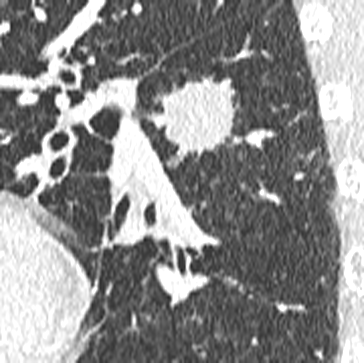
Thoracic CT, enlarged sagittal reformatted image, lung window settings.
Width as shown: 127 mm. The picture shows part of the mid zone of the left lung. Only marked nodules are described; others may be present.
FINDINGS: Solid nodule in the left mid zone, about 27 x 24 mm. It is of uniform soft-tissue density and hides the vessels within it.
IMPRESSION: Left mid zone: solid nodule, 27 mm.